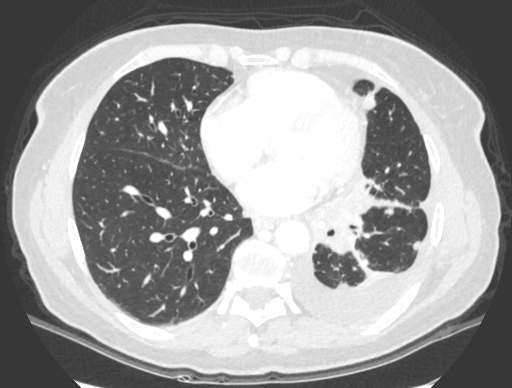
Thoracic CT, axial slice, lung window settings.
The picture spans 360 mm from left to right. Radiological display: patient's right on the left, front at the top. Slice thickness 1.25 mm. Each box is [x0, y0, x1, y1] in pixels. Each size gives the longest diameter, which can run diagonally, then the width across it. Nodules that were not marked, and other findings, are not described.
Two nodules are seen on this slice. (1) 0.8 x 0.6 cm solid nodule in the left lung, within [384, 208, 395, 216]. (2) Nodule, 0.6 x 0.5 cm, in the left lung, posteriorly, within [414, 242, 421, 249].